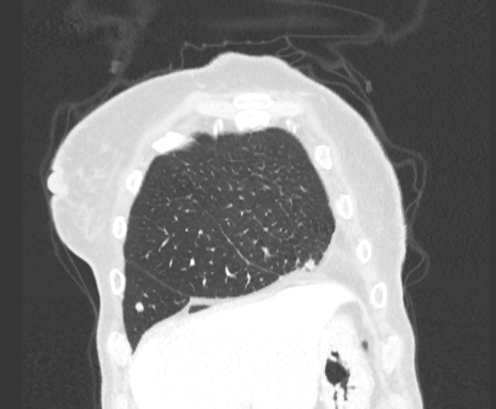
CT of the lungs, coronal reformatted image, lung window.
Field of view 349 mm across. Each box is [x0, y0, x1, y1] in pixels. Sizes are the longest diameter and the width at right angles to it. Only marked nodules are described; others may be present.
FINDINGS: This plane shows an oval solid pulmonary nodule of about 7 by 5 mm in the right lung. It is dense throughout, with no ground-glass part. Position: [136, 302, 143, 310].
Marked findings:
7 mm solid pulmonary nodule in the right lung.